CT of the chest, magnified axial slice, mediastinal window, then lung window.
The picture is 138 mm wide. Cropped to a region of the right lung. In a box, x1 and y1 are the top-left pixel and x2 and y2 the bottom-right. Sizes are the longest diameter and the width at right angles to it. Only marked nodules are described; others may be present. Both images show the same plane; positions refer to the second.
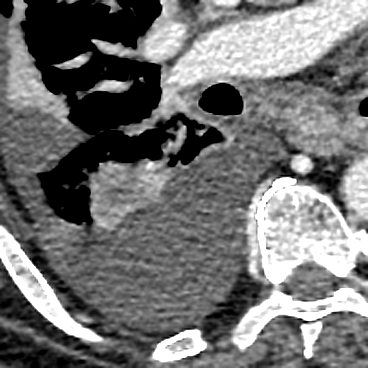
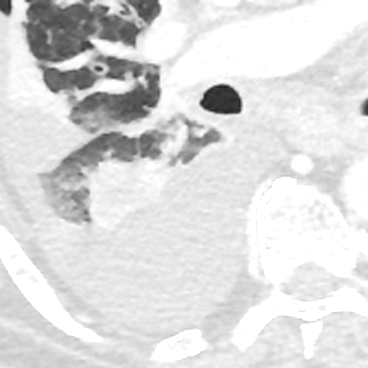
FINDINGS: A solid lung mass is seen in the right lung; it measures about 3.7 x 2.8 cm on this slice. It is of uniform soft-tissue density and hides the vessels within it. On the soft-tissue window it remains visible, about 80 HU. Location on the image: x1=86 y1=158 x2=176 y2=229.
Summary: Solid lung mass in the right lung, 3.7 cm.